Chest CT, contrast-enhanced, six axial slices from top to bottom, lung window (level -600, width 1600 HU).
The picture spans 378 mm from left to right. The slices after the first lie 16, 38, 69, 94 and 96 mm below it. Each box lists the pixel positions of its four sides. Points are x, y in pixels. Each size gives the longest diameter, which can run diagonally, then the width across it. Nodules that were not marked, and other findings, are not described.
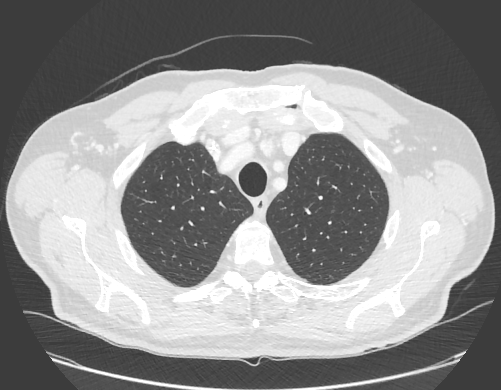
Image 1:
No marked nodule on this slice.
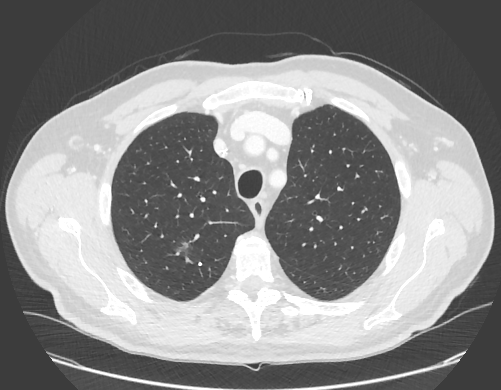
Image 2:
This slice shows a part-solid pulmonary nodule of about 1.1 x 1.0 cm in the right upper zone, surrounded by aerated lung. Location on the image: left=177, top=242, right=188, bottom=255.
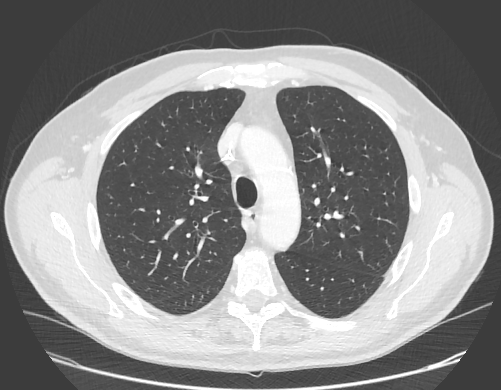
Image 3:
No nodule is recorded at this level.
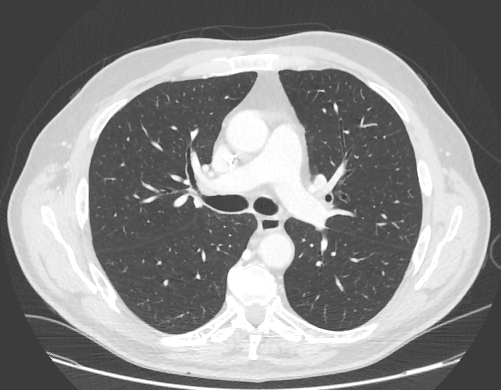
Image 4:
No marked nodule on this slice.
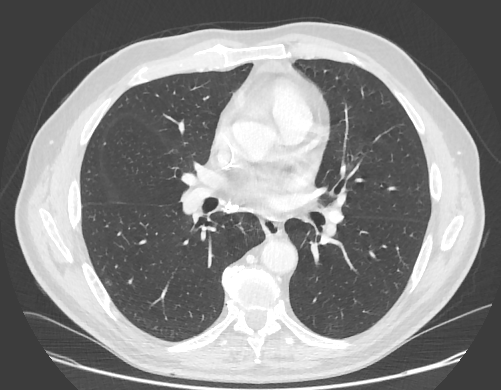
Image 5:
This slice shows a ground-glass pulmonary nodule of about 0.7 x 0.5 cm in the mid zone of the right lung, posterior. Its bounding box is left=105, top=278, right=112, bottom=285.
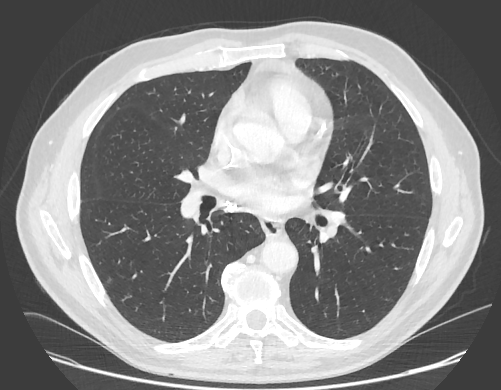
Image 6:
This slice shows a ground-glass pulmonary nodule of about 0.6 x 0.4 cm in the right mid zone, posteriorly. No solid component is seen. Average density about -650 HU. It lies at (110, 280).
IMPRESSION: Two nodules are seen on these slices in the right lung.